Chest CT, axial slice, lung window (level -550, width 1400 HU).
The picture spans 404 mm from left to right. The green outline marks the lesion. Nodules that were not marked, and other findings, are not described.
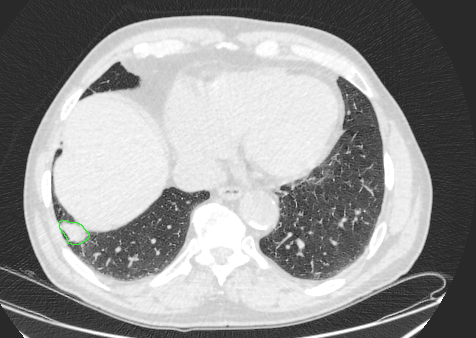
FINDINGS: A solid lung nodule is seen in the right lung, posterior; it measures about 27 x 18 mm on this slice. It is dense throughout, with no ground-glass part.